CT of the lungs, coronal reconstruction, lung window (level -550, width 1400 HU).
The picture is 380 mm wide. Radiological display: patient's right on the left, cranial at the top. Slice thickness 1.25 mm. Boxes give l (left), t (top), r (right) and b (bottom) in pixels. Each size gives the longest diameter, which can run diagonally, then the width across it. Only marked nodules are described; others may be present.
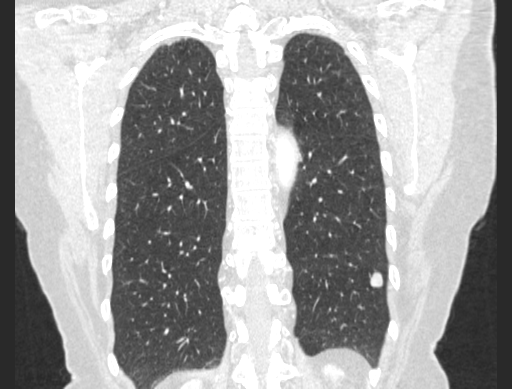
Solid nodule in the lower zone of the left lung, about 1.2 x 1.0 cm. It is of uniform soft-tissue density and hides the vessels within it. Position: l=371, t=273, r=382, b=285.